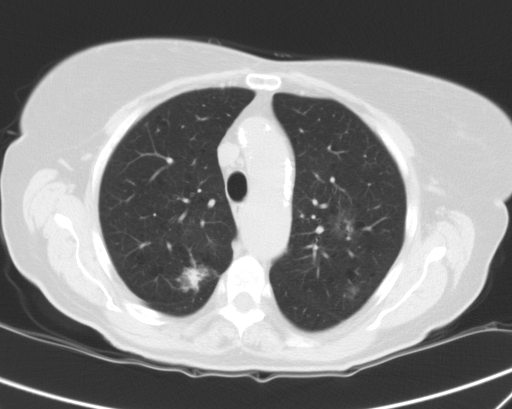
Thoracic CT without contrast, series of six axial images, cranial to caudal, lung window settings.
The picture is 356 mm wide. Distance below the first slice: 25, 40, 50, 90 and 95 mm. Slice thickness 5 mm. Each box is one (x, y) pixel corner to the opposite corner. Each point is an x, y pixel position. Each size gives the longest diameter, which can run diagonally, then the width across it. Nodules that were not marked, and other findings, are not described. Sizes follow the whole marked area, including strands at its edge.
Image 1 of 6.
There is a nodule in the right upper lung, posteriorly, measuring about 2.4 x 2.0 cm. Location on the image: (177, 264) to (210, 293).
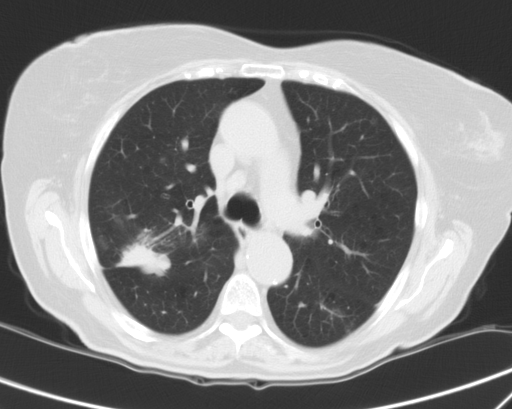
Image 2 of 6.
This slice shows at least two lesions. (1) Group of merging nodules or irregular mass, 3.9 x 3.4 cm, in the upper zone of the right lung, posteriorly, within (116, 229) to (171, 276). (2) 0.4 x 0.3 cm nodule in the right upper lung, at (162, 160).
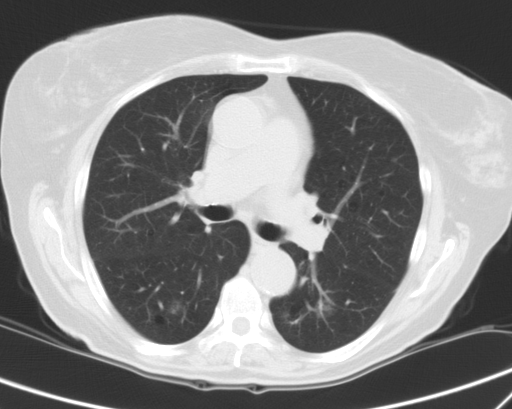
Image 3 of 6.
Nodule in the mid zone of the right lung, posteriorly, about 1.0 x 0.5 cm. It lies within (169, 304) to (181, 313).
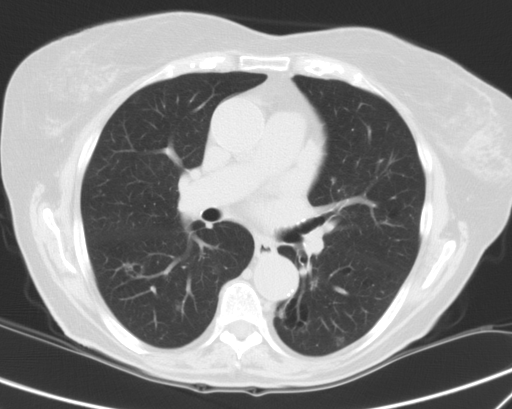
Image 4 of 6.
Two nodules are seen on this slice. (1) 0.3 x 0.2 cm nodule in the left mid lung, posterior, subpleural, at (316, 345). (2) Nodule, 0.7 x 0.5 cm, in the mid zone of the left lung, posteriorly, subpleural, within (337, 337) to (344, 345).
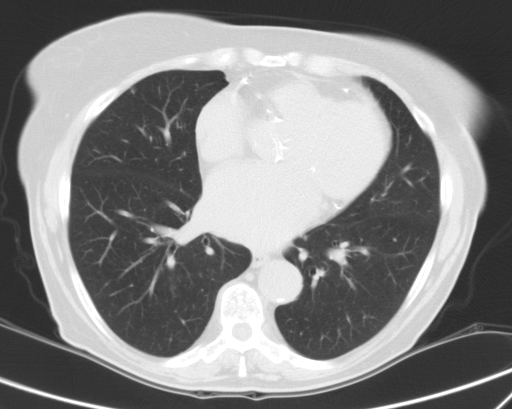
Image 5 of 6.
A nodule is seen in the right lung, anterior, abutting the pleura; it measures about 0.4 x 0.4 cm on this slice. Position: (133, 90).
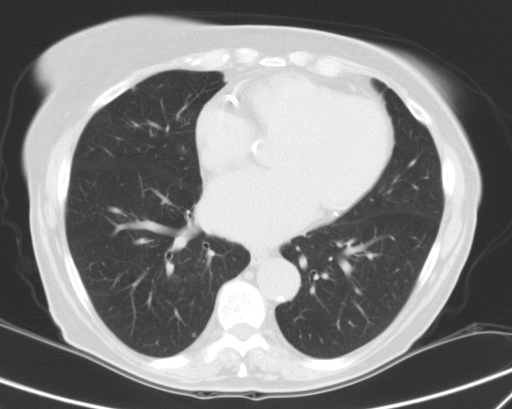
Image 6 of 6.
A nodule is seen in the lower zone of the right lung, posteriorly; it measures about 0.4 x 0.4 cm on this slice. It lies at (194, 335).
IMPRESSION: Multiple pulmonary lesions in both lungs.